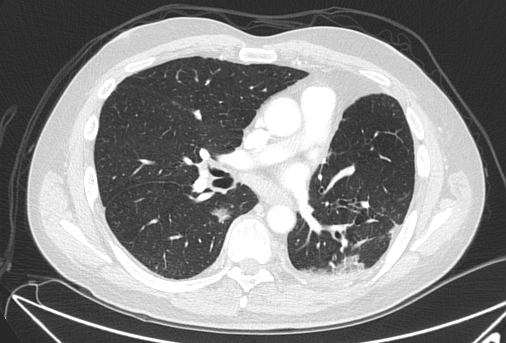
Thoracic CT, contrast-enhanced, series of three axial images, cranial to caudal, lung window.
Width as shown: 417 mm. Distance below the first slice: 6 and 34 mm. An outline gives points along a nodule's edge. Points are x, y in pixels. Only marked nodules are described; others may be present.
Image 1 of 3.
Nodule in the mid zone of the right lung, about 14 x 12 mm. Outline: 212,214 218,214 220,217 220,221 221,220 222,223 224,223 223,219 228,216 225,214 226,210 222,209 220,211 218,211 217,213.
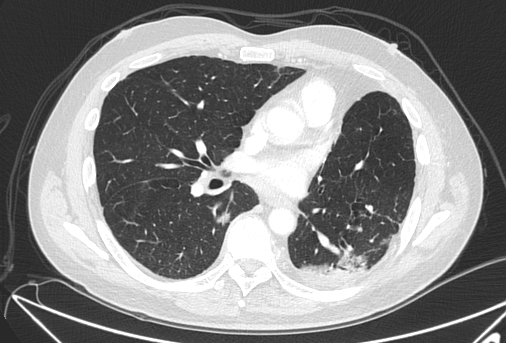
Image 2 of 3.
The nodule measures about 13 x 9 mm here. Its edge follows 227,211 221,220 218,221 218,223 222,222 223,226 224,226 224,223 229,219 229,215.
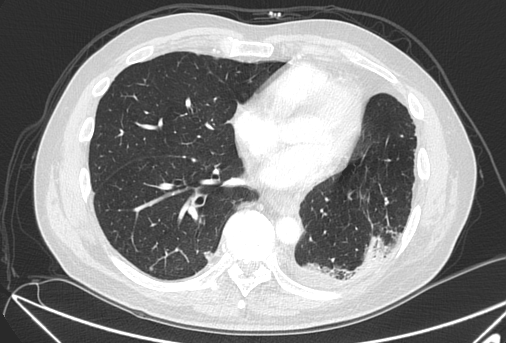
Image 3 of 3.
No nodule is recorded at this level.
IMPRESSION: Nodule in the mid zone of the right lung, up to 14 mm on these images.